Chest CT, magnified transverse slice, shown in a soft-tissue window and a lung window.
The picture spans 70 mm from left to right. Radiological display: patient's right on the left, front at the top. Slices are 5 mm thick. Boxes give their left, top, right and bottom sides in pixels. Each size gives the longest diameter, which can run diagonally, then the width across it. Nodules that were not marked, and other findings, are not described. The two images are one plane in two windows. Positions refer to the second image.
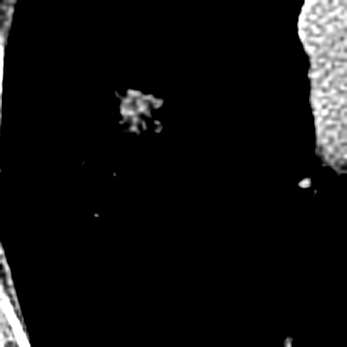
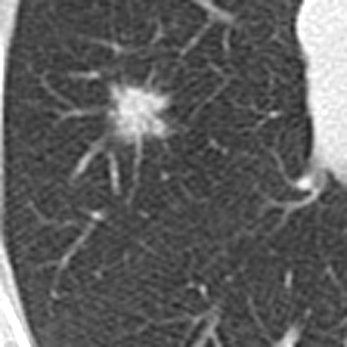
Findings: A nodule is seen in the lung, surrounded by aerated lung; it measures about 1.3 x 1.3 cm on this slice. It lies within left=115, top=93, right=169, bottom=145.
IMPRESSION: Nodule in the lung, 1.3 cm.